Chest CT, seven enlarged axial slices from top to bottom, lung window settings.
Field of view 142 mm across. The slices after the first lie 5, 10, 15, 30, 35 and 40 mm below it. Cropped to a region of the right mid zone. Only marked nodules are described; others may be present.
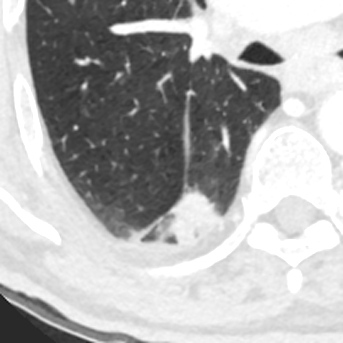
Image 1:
This slice shows a solid mass of about 24 x 21 mm in the right mid lung.
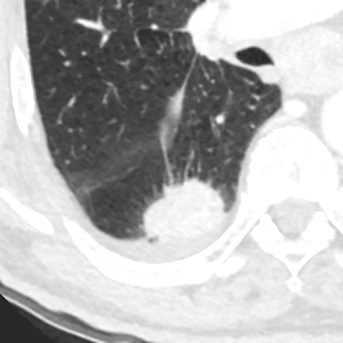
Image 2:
Solid mass in the right mid zone, about 34 x 27 mm.
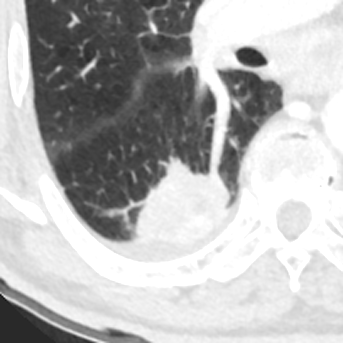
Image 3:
Solid mass in the mid zone of the right lung, about 46 x 32 mm.
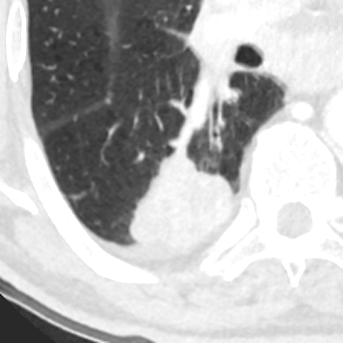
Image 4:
Solid mass in the mid zone of the right lung, about 45 x 37 mm. It is of uniform soft-tissue density and hides the vessels within it.
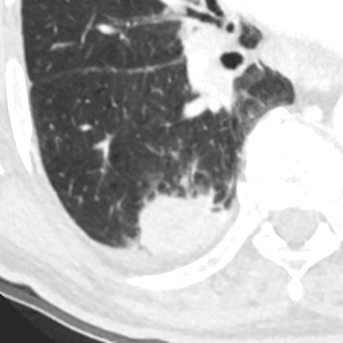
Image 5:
Solid mass in the mid zone of the right lung, about 40 x 25 mm.
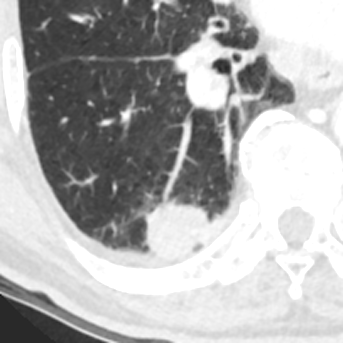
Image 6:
There is a solid mass in the mid zone of the right lung, measuring about 33 x 22 mm.
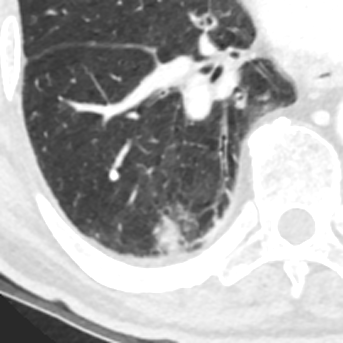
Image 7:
This slice shows a solid mass of about 18 x 11 mm in the mid zone of the right lung.
Impression: Solid mass in the right mid zone, up to 46 mm on these images.